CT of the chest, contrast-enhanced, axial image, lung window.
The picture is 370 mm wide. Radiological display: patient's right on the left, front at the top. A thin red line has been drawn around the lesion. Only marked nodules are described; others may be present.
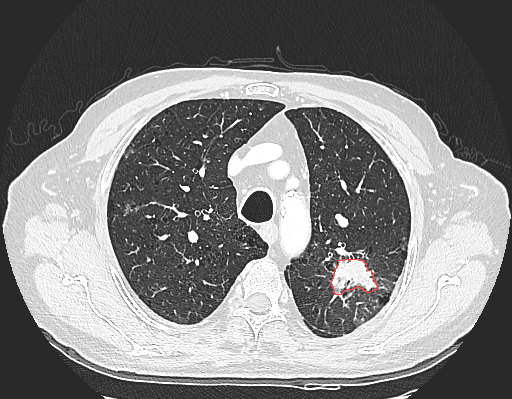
Findings: Solid mass in the left upper zone, about 33 by 30 mm.